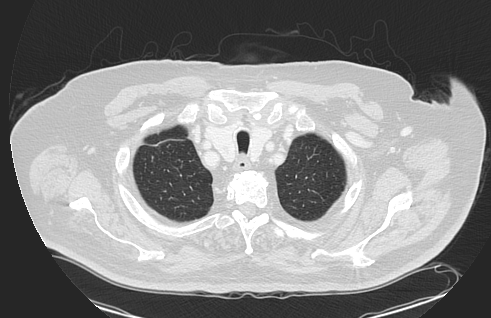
Chest CT, contrast-enhanced, six axial slices from top to bottom, lung window settings.
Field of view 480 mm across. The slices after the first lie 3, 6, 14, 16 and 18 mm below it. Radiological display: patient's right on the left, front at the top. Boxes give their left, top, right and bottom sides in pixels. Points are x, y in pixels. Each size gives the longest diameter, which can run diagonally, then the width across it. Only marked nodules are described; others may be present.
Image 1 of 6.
No nodule is marked on this slice.
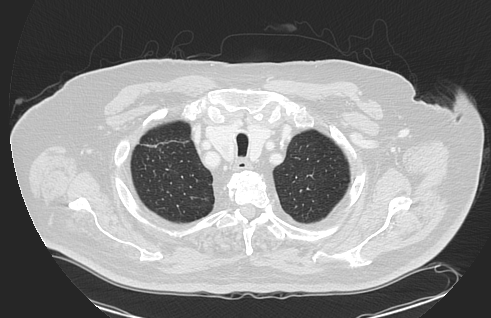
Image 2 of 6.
No nodule is recorded at this level.
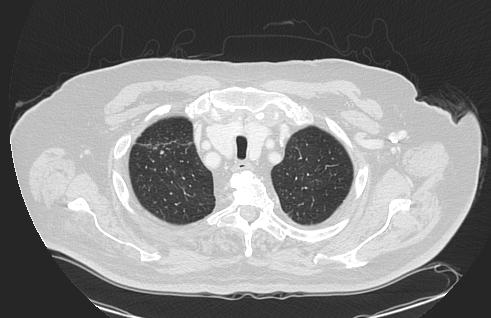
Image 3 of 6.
A nodule is seen in the right upper lobe, away from the chest wall; it measures about 4 mm on this slice. Location on the image: (162, 152).
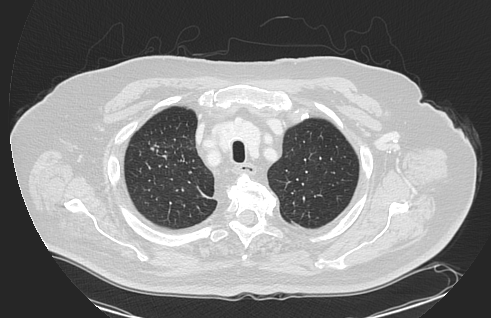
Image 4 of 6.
There is a nodule in the right upper lobe, away from the chest wall, measuring about 6 by 4 mm. Position: (152, 149).
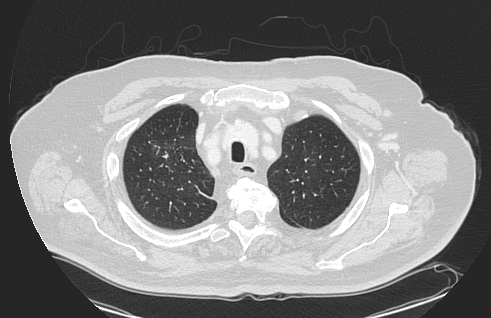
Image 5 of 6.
There is a solid lesion in the right upper lobe, measuring about 6 mm. It lies within left=163, top=154, right=169, bottom=158.
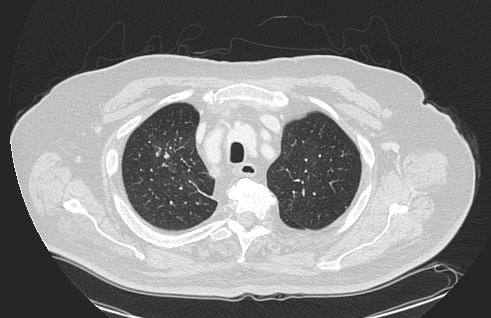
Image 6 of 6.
This slice shows two pulmonary nodules. (1) Solid lesion, 5 mm, in the right upper lobe, at (157, 154). (2) 6 mm solid lesion in the right upper lobe, at (166, 156).
Conclusion: These slices show multiple nodules in the right lung.